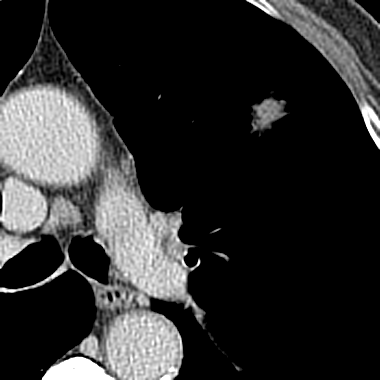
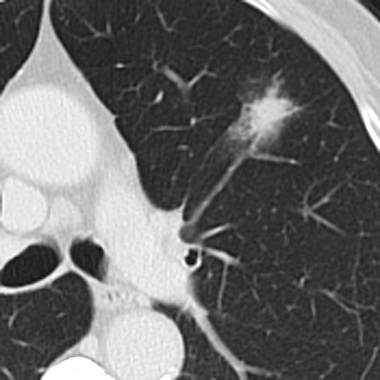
CT of the chest, magnified transverse slice, shown in a soft-tissue window and a lung window.
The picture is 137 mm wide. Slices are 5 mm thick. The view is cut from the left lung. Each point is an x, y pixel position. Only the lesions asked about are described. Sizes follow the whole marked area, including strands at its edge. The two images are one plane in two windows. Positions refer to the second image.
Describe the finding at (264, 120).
Irregular nodule or cluster of touching nodules in the left lung, about 2.8 x 1.6 cm.